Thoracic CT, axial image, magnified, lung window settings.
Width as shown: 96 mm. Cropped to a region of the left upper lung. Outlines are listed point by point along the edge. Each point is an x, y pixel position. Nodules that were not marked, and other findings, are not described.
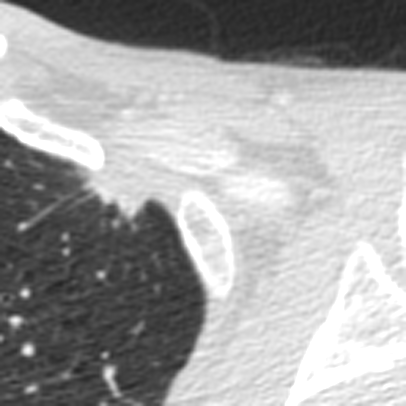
FINDINGS: There is a solid lung nodule in the upper zone of the left lung, measuring about 18 by 8 mm. Its edge follows 82,174 82,190 127,219 138,218 150,205 152,198 136,189.